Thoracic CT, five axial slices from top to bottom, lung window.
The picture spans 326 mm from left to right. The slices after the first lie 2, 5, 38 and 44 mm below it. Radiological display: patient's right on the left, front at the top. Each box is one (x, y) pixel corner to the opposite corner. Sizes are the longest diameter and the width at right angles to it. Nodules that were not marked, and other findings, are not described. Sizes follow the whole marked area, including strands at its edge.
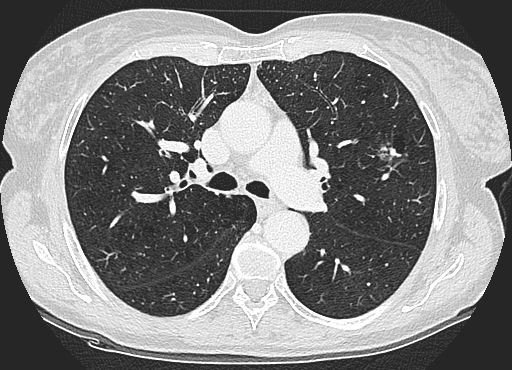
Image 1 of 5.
Part-solid pulmonary nodule in the mid zone of the left lung, surrounded by aerated lung, about 11 by 10 mm. It has both a ground-glass part and a denser solid part. Location on the image: (379, 146) to (394, 162).
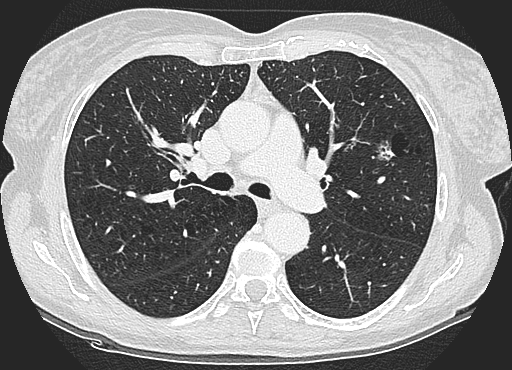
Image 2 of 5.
This slice shows a part-solid pulmonary nodule of about 13 by 11 mm in the mid zone of the left lung, away from the chest wall. Its solid component is about 9 mm across. It lies within (379, 142) to (394, 161).
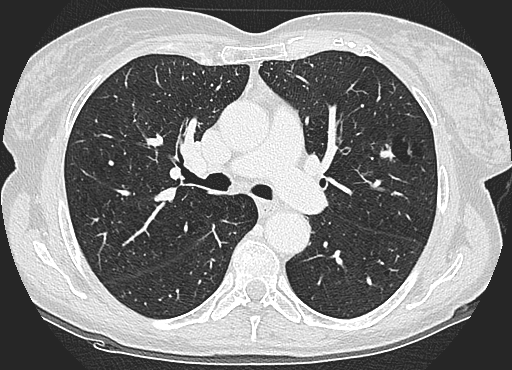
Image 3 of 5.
This slice shows a pulmonary nodule of about 8 by 6 mm in the mid zone of the left lung. Its bounding box is (381, 150) to (391, 157).
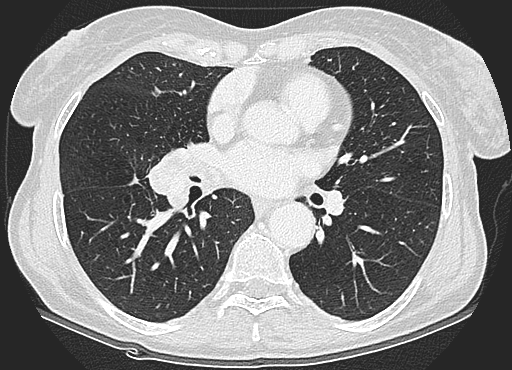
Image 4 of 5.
This slice shows a solid mass of about 53 by 38 mm in the right lung. Its bounding box is (149, 150) to (231, 208).
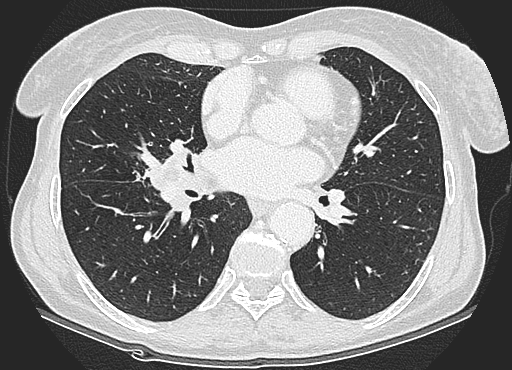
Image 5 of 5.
There is an irregular mass or group of merging nodules in the right lung, measuring about 53 by 37 mm. Position: (142, 141) to (202, 223).
IMPRESSION: Multiple pulmonary lesions in both lungs.